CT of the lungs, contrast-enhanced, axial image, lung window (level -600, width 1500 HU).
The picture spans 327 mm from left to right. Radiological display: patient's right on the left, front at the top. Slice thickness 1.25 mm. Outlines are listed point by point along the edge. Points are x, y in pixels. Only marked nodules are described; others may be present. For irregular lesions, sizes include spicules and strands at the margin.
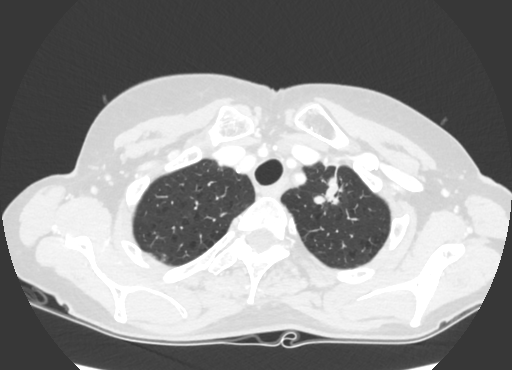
{"findings": "This slice shows a solid nodule of about 2.1 x 1.4 cm in the left upper lobe.", "position": "335,176 330,180 329,184 331,186 326,193 326,198 318,196 314,201 321,204 325,202 327,197 334,204 339,202 337,197 333,197 337,189."}